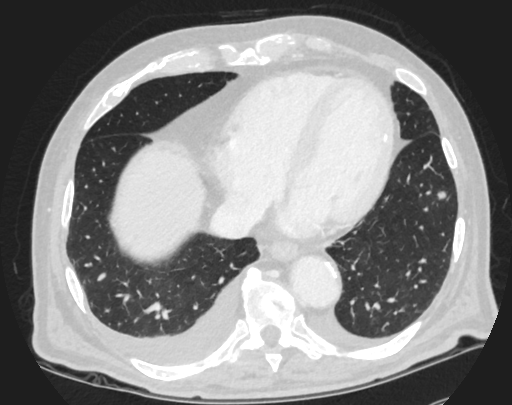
CT of the lungs, axial slice, lung window settings.
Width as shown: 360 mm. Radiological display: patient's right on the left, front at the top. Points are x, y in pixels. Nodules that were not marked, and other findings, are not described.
There is a nodule in the basal zone of the left lung, measuring about 0.5 x 0.5 cm. It is larger on the slices above. Location on the image: (443, 195).